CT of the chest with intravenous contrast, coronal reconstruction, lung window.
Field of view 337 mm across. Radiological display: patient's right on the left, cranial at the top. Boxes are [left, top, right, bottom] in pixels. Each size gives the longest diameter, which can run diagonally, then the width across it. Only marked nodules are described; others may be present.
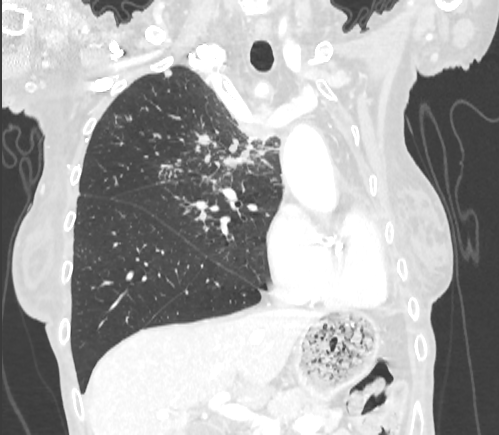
Findings: A nodule is seen in the right lung; it measures about 6 mm on this plane. Location on the image: [165, 70, 172, 77].
Summary: Right lung: nodule, 6 mm.